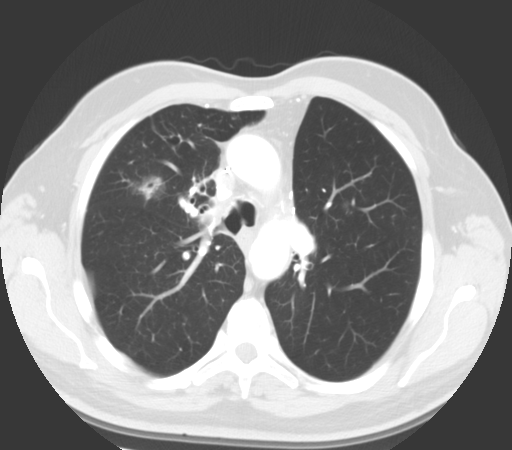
Thoracic CT with intravenous contrast, whole-chest slice followed by magnified views.
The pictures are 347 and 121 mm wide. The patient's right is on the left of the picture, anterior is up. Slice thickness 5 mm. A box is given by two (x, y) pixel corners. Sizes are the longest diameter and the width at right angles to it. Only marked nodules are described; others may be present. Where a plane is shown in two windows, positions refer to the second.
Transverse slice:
Nodule in the right lung, surrounded by aerated lung, about 1.9 x 1.7 cm. Its bounding box is (138, 175)-(165, 199).
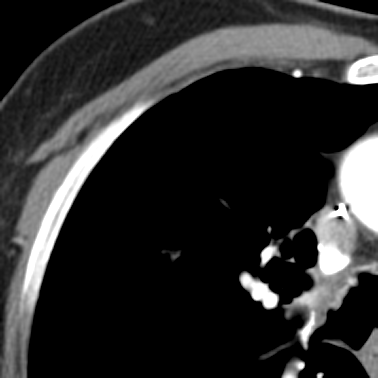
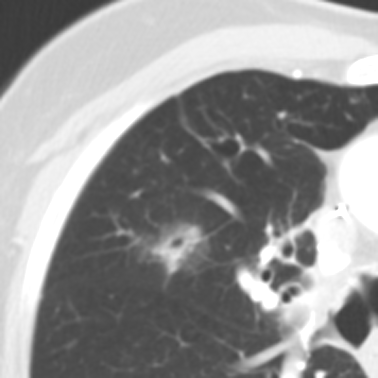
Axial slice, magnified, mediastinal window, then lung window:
Rounded nodule in the right lung, away from the chest wall, about 1.9 x 1.7 cm. Position: (151, 221)-(209, 273).
Summary: Nodule in the right lung, up to 1.9 cm on these images.